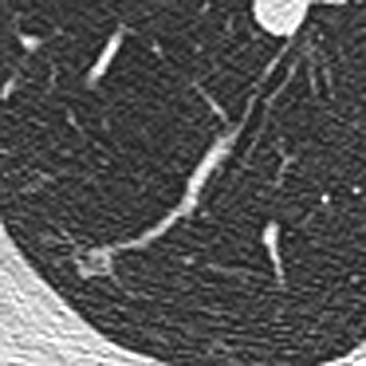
CT of the lungs, targeted axial slice, lung window (level -500, width 1500 HU).
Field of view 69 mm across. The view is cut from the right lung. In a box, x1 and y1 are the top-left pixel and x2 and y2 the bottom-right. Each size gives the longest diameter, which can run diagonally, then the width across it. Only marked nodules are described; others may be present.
FINDINGS: A nodule is seen in the right lung; it measures about 6 mm on this slice. Location on the image: x1=83 y1=252 x2=113 y2=278.